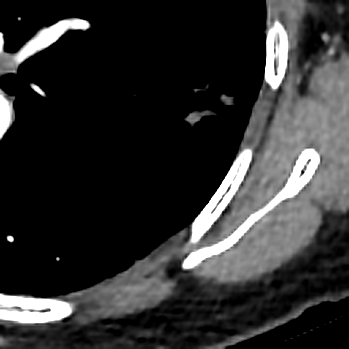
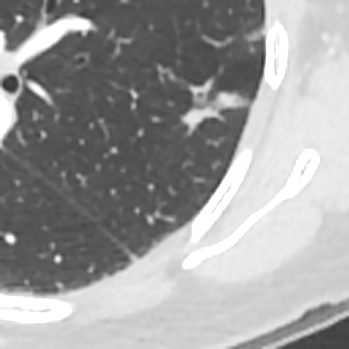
Chest CT, axial slice, magnified, shown in a soft-tissue window and a lung window.
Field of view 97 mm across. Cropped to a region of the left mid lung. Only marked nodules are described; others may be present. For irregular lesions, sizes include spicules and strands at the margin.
- Findings: An irregular lung nodule is seen in the left mid zone; it measures about 21 x 9 mm on this slice.
- Impression: Lung nodule in the mid zone of the left lung, 21 mm.